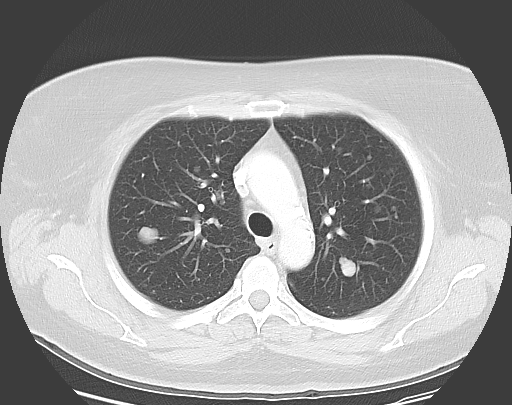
Thoracic CT, seven axial slices from top to bottom, lung window.
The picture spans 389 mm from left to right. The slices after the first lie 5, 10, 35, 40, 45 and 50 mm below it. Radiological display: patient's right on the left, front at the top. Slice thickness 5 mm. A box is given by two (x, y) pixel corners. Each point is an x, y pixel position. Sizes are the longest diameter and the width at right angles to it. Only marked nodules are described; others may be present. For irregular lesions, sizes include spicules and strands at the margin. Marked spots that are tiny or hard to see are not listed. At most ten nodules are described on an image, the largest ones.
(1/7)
This slice shows four pulmonary nodules. (1) Nodule, 17 x 16 mm, in the right upper zone, surrounded by aerated lung, within (137, 227)-(158, 245). (2) Nodule, 5 mm, in the right upper lung, away from the chest wall, at (227, 250). (3) Nodule, 4 mm, in the left upper lung, posterior, at (323, 278). (4) 17 x 12 mm nodule in the left upper lung, posterior, away from the chest wall, within (338, 256)-(356, 276).
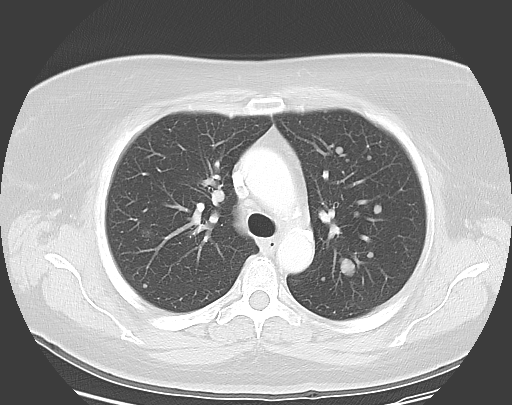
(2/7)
This slice shows nine pulmonary nodules. (1) 5 mm nodule in the right upper zone, posteriorly, subpleural, at (144, 285). (2) 6 x 4 mm nodule in the left upper zone, posterior, away from the chest wall, at (323, 279). (3) 7 mm nodule in the left upper zone, anteriorly, surrounded by aerated lung, within (334, 147)-(342, 154). (4) 4 mm nodule in the upper zone of the left lung, anteriorly, surrounded by aerated lung, at (348, 160). (5) 14 x 12 mm nodule in the left upper zone, posteriorly, away from the chest wall, within (341, 259)-(356, 274). (6) Nodule, 7 mm, in the left upper lung, surrounded by aerated lung, within (354, 210)-(361, 218). (7) 4 mm nodule in the left upper zone, anteriorly, surrounded by aerated lung, at (369, 157). (8) Nodule, 7 mm, in the left upper lung, surrounded by aerated lung, within (367, 252)-(375, 259). (9) Nodule, 8 x 6 mm, in the left upper zone, surrounded by aerated lung, within (373, 204)-(382, 213).
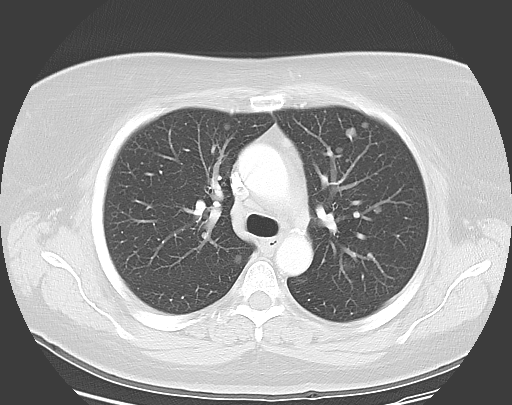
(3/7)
This slice shows six pulmonary nodules. (1) Nodule, 6 mm, in the right lung, anteriorly, subpleural, within (224, 123)-(230, 130). (2) Nodule, 9 x 7 mm, in the right lung, posteriorly, within (234, 253)-(242, 263). (3) Nodule, 5 mm, in the left upper zone, anterior, at (339, 150). (4) Nodule, 8 mm, in the left lung, anterior, within (348, 128)-(356, 138). (5) 6 mm nodule in the left upper zone, anterior, close to the pleura, within (362, 122)-(368, 128). (6) Nodule, 8 x 6 mm, in the upper zone of the left lung, surrounded by aerated lung, within (374, 204)-(381, 213).
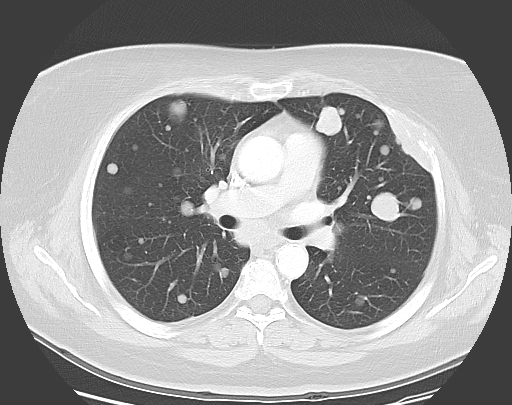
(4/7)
This slice shows many nodules. (1) Nodule, 10 x 9 mm, in the right mid lung, close to the pleura, within (108, 163)-(118, 174). (2) 16 x 13 mm nodule in the mid zone of the right lung, anteriorly, within (170, 101)-(185, 121). (3) 8 mm nodule in the right mid zone, posteriorly, within (177, 294)-(186, 304). (4) 13 x 12 mm nodule in the right mid lung, within (180, 200)-(195, 216). (5) Nodule, 26 x 21 mm, in the mid zone of the left lung, anteriorly, abutting the mediastinal or hilar structures, within (317, 107)-(344, 137). (6) 8 mm nodule in the left mid lung, posteriorly, within (354, 298)-(364, 306). (7) Nodule, 8 mm, in the mid zone of the left lung, anterior, within (372, 120)-(381, 129). (8) 10 x 8 mm nodule in the left mid zone, anteriorly, close to the pleura, within (380, 143)-(388, 155). (9) Nodule, 23 x 22 mm, in the left mid zone, surrounded by aerated lung, within (370, 194)-(398, 221). (10) Nodule, 11 x 10 mm, in the left mid lung, within (408, 198)-(421, 209).
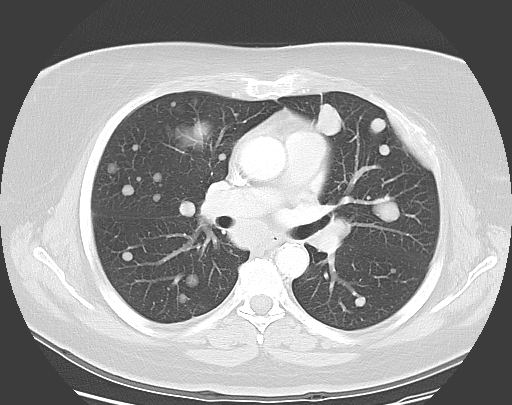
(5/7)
Numerous pulmonary nodules are seen on this slice. (1) Nodule, 10 x 9 mm, in the mid zone of the right lung, within (121, 185)-(133, 194). (2) 10 x 8 mm nodule in the right mid zone, surrounded by aerated lung, within (123, 250)-(132, 262). (3) Nodule, 14 x 13 mm, in the right mid zone, within (180, 201)-(195, 217). (4) 11 x 9 mm nodule in the right mid zone, posteriorly, surrounded by aerated lung, within (187, 275)-(198, 287). (5) 30 x 22 mm solid nodule in the mid zone of the right lung, anterior, within (174, 120)-(211, 148). (6) 25 x 20 mm nodule in the left mid zone, anteriorly, abutting the mediastinal or hilar structures, within (316, 101)-(341, 133). (7) 20 x 14 mm nodule in the left mid zone, within (324, 220)-(349, 237). (8) 11 x 8 mm nodule in the mid zone of the left lung, posteriorly, away from the chest wall, within (355, 295)-(365, 307). (9) 13 x 11 mm nodule in the left mid lung, anterior, within (370, 118)-(386, 131). (10) Nodule, 21 x 18 mm, in the left mid zone, surrounded by aerated lung, within (374, 200)-(398, 222).
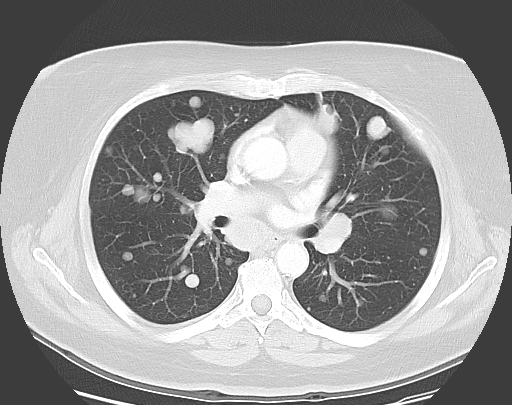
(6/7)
Numerous pulmonary lesions are seen on this slice. (1) Nodule, 9 mm, in the right mid lung, surrounded by aerated lung, within (122, 252)-(132, 261). (2) Cluster of touching nodules or irregular nodule, 24 x 14 mm, in the right mid zone, surrounded by aerated lung, within (122, 185)-(161, 203). (3) Nodule, 9 x 7 mm, in the mid zone of the right lung, surrounded by aerated lung, within (153, 172)-(161, 183). (4) Solid mass, 36 x 26 mm, in the mid zone of the right lung, anteriorly, within (168, 121)-(214, 151). (5) 13 x 10 mm nodule in the right mid zone, posteriorly, surrounded by aerated lung, within (184, 275)-(199, 286). (6) 11 x 10 mm nodule in the mid zone of the right lung, anteriorly, peripheral, within (190, 94)-(202, 107). (7) 22 x 12 mm nodule in the mid zone of the left lung, anteriorly, within (321, 106)-(337, 133). (8) 33 x 23 mm mass in the left mid lung, against the mediastinum or hilum, within (318, 214)-(351, 254). (9) Nodule, 19 x 18 mm, in the left mid zone, anterior, within (365, 116)-(388, 139). (10) 13 x 12 mm nodule in the left mid zone, within (383, 204)-(397, 219).
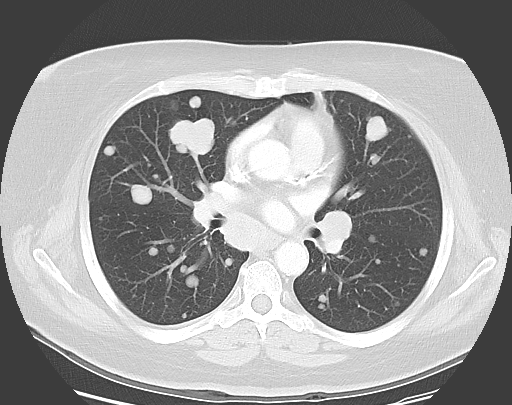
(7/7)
Numerous pulmonary lesions are seen on this slice. (1) Nodule, 8 mm, in the mid zone of the right lung, anteriorly, peripheral, within (105, 145)-(115, 155). (2) 17 x 16 mm nodule in the right mid zone, surrounded by aerated lung, within (132, 184)-(151, 204). (3) Nodule, 7 mm, in the right mid lung, away from the chest wall, within (166, 243)-(174, 251). (4) Nodule, 11 x 11 mm, in the right mid zone, posteriorly, surrounded by aerated lung, within (185, 275)-(197, 288). (5) Solid mass, 35 x 29 mm, in the mid zone of the right lung, anterior, subpleural, within (170, 120)-(214, 153). (6) 10 x 9 mm nodule in the right mid zone, anterior, subpleural, within (190, 96)-(200, 107). (7) Nodule, 7 mm, in the left mid zone, posterior, away from the chest wall, within (318, 295)-(326, 302). (8) 10 x 9 mm nodule in the left mid zone, anterior, surrounded by aerated lung, within (370, 152)-(381, 164). (9) Nodule, 20 x 18 mm, in the left mid lung, anteriorly, within (365, 116)-(387, 141). (10) Nodule, 8 x 6 mm, in the left mid lung, peripheral, within (418, 248)-(427, 256).
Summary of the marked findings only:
Multiple pulmonary lesions in both lungs.